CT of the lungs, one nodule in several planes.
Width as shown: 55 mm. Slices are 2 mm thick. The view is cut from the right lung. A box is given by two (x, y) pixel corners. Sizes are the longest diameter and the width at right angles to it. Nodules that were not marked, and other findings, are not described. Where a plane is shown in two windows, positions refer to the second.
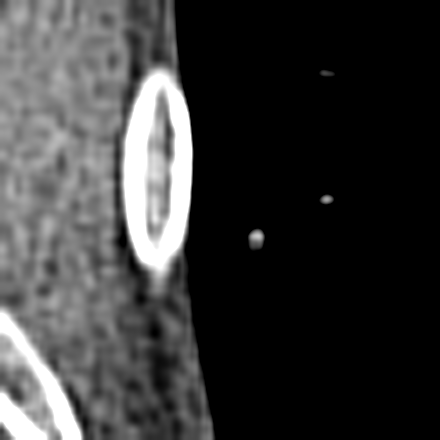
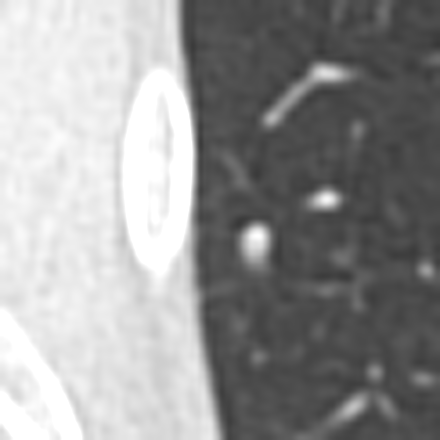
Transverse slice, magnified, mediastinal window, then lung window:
A nodule is seen in the right lung, peripheral; it measures about 7 mm on this slice. It lies about 5 mm from the chest wall pleura. Its bounding box is (238, 224)-(280, 273).
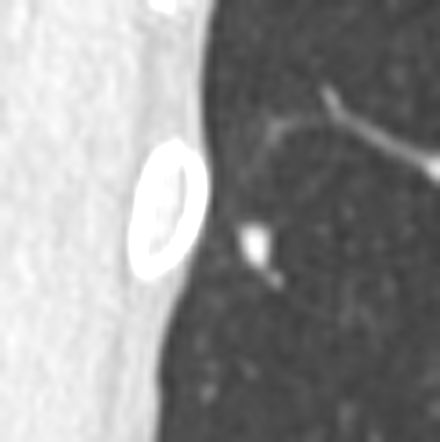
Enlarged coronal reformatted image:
A nodule is seen in the right lung; it measures about 6 mm on this plane. Its bounding box is (237, 225)-(278, 272).
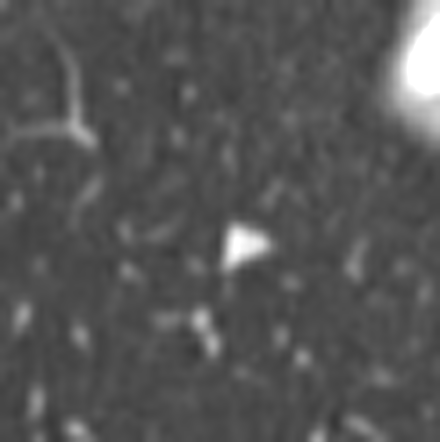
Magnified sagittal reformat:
Nodule in the right lung, about 7 mm. Its bounding box is (224, 225)-(275, 271).
Summary: Nodule in the right lung. It measures 7 mm on its widest slice and 6 mm from top to bottom, volume about 110 mm³.